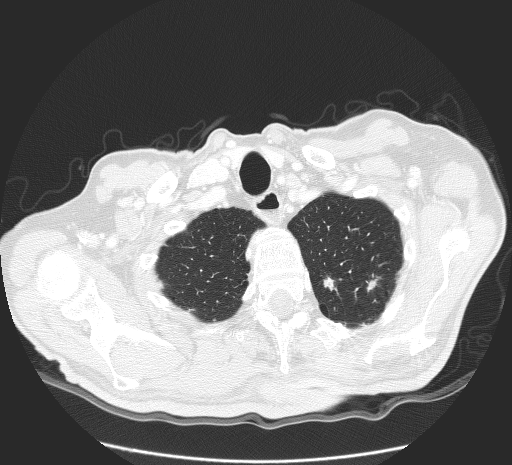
CT of the lungs, axial image, lung window settings.
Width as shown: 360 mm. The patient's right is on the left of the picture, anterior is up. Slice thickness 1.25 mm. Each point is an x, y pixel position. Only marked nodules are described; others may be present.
FINDINGS: Two nodules are seen on this slice. (1) Solid nodule, 1.2 x 0.8 cm, in the left lung, posteriorly, at (329, 283). (2) Solid nodule, 1.3 x 0.6 cm, in the left lung, posteriorly, at (372, 285).
Impression: Two pulmonary nodules in the left lung, the largest 1.3 cm on this slice.